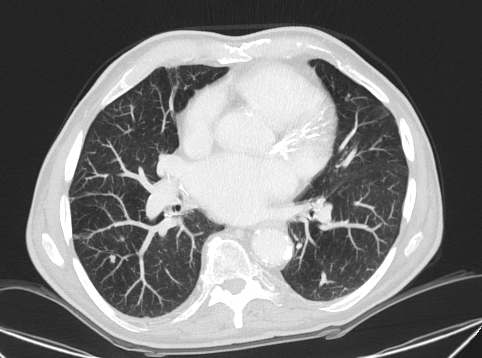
Thoracic CT, contrast-enhanced, axial MIP over 8 mm, lung window (level -450, width 1500 HU).
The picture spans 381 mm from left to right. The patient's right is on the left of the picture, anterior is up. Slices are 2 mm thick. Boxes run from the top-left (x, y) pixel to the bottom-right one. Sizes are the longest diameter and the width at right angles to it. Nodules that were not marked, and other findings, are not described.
Findings: There is a round lung nodule in the right lung, posterior, measuring about 8 mm. Its bounding box is (109, 255) to (116, 263).
Impression: Lung nodule in the right lung, 7 mm in average diameter.